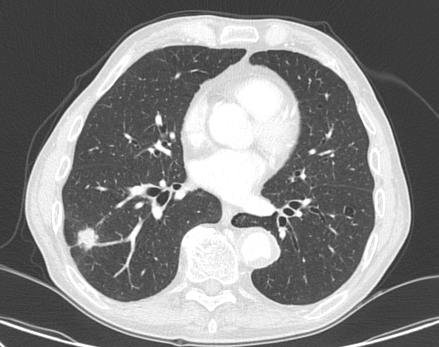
Thoracic CT with intravenous contrast, series of six axial images, cranial to caudal, lung window settings.
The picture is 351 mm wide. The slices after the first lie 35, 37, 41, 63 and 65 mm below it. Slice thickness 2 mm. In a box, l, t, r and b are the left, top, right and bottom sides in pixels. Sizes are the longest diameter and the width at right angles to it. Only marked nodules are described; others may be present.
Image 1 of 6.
There is a solid nodule in the right lung, posteriorly, measuring about 18 by 17 mm. It is of uniform soft-tissue density and hides the vessels within it. Its bounding box is l=77, t=228, r=98, b=250.
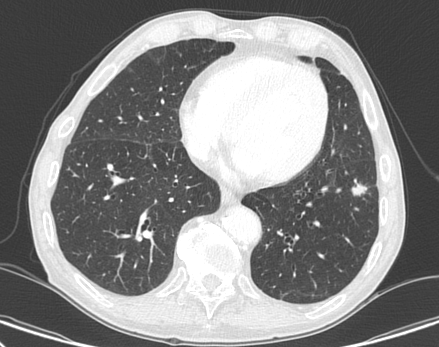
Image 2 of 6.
This slice shows a solid nodule of about 14 by 11 mm in the left lower lobe, close to the pleura. Position: l=352, t=184, r=368, b=196.
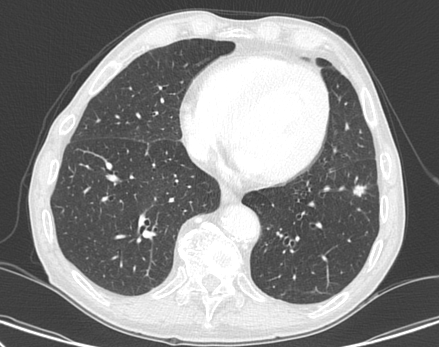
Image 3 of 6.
Solid nodule in the left lower lobe, close to the pleura, about 14 by 9 mm. Position: l=352, t=184, r=368, b=196.
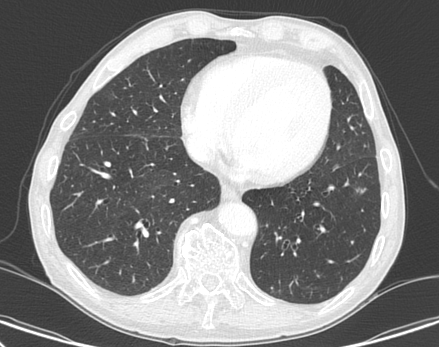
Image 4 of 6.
There is a solid nodule in the left lower lobe, measuring about 8 by 6 mm. Location on the image: l=357, t=187, r=366, b=194.
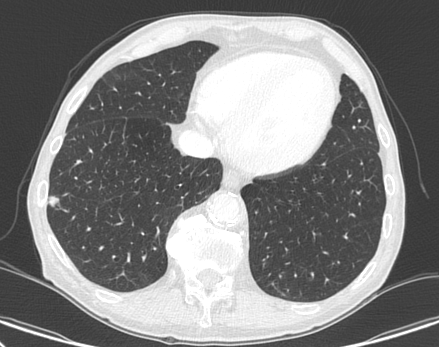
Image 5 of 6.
A solid nodule is seen in the right lower lobe, against the costal pleura; it measures about 10 by 8 mm on this slice. Its bounding box is l=49, t=196, r=59, b=207.
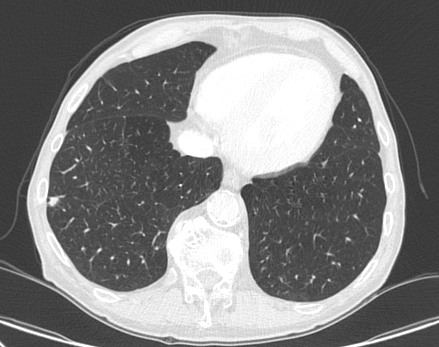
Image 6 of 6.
Cluster of touching nodules or irregular nodule in the right lower lobe, abutting the pleura, about 15 by 9 mm. It lies within l=48, t=196, r=64, b=206.
Conclusion: These slices show multiple nodules in both lungs.